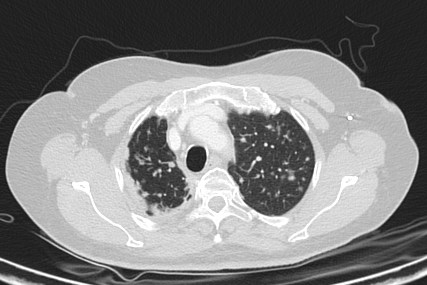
Chest CT, contrast-enhanced, axial image, lung window.
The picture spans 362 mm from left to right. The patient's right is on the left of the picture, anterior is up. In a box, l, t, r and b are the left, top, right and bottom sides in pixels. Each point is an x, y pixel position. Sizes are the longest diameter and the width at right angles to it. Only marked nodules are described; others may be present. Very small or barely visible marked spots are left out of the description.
Description: At least six nodules are seen on this slice. (1) 0.5 x 0.4 cm nodule in the left upper zone, at (241, 180). (2) Nodule, 0.5 x 0.4 cm, in the left upper lung, anterior, at (241, 140). (3) 0.3 x 0.2 cm nodule in the left upper zone, posteriorly, at (276, 195). (4) Nodule, 0.6 x 0.4 cm, in the left upper lung, within l=288, t=176, r=295, b=180. (5) Nodule, 0.4 x 0.4 cm, in the upper zone of the left lung, posterior, at (301, 188). (6) Nodule, 0.5 x 0.4 cm, in the left upper zone, close to the pleura, at (308, 159).
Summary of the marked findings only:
Multiple pulmonary nodules in the left lung, up to 0.6 cm here.